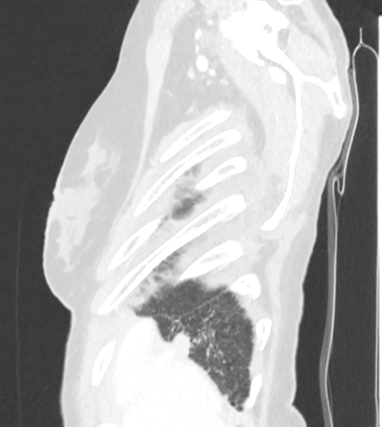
Chest CT, sagittal reformat, lung window.
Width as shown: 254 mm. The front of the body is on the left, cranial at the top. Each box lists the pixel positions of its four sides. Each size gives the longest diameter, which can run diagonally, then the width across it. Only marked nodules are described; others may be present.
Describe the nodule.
This plane shows a solid nodule of about 16 by 14 mm in the basal lung.
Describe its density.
It is dense throughout, with no ground-glass part.
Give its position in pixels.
Location on the image: left=172, top=333, right=190, bottom=353.